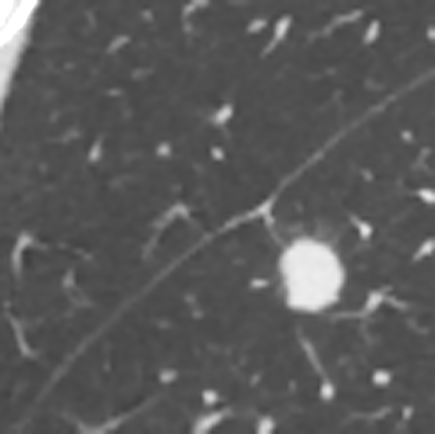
CT of the chest, targeted sagittal reconstruction, lung window settings.
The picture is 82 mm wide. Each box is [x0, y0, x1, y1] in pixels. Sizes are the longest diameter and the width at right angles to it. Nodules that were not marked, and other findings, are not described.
On this image: There is a solid nodule in the lung, measuring about 16 x 15 mm. Position: [277, 238, 348, 311].